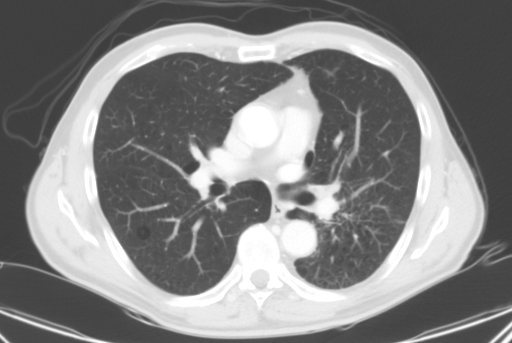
Thoracic CT, contrast-enhanced, four axial slices from top to bottom, lung window settings.
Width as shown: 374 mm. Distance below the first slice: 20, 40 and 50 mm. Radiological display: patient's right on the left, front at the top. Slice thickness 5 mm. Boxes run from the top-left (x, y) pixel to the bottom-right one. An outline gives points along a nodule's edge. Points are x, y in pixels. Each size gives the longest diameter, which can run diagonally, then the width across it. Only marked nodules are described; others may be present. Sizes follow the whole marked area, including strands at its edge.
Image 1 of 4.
No nodule is recorded at this level.
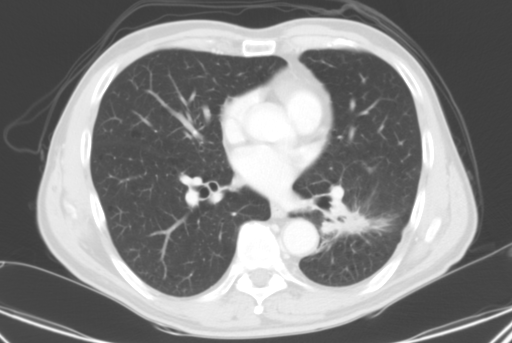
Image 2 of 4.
This slice shows a solid mass of about 26 by 17 mm in the left lung, posterior. Its bounding box is (333, 212) to (368, 233).
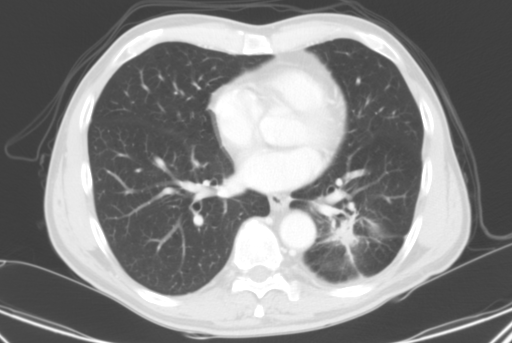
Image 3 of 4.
It measures about 28 by 18 mm on this slice. Its edge follows 353,221 349,230 346,227 345,230 337,230 332,238 342,237 341,241 346,244 351,259 348,245 356,241 352,236.
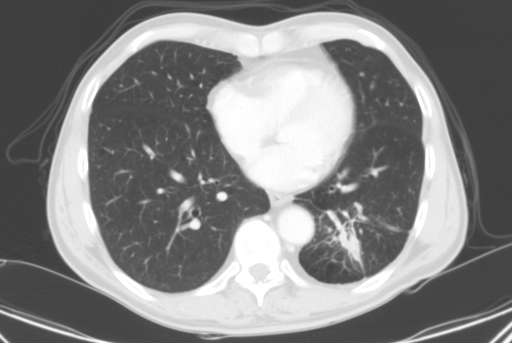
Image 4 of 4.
About 28 by 12 mm here. Outline: 341,226 339,229 342,231 339,238 342,245 350,250 354,257 359,260 358,242 354,232 351,236 352,241 349,242 346,239 343,226.
IMPRESSION: Mass in the left lung, up to 28 mm on these images.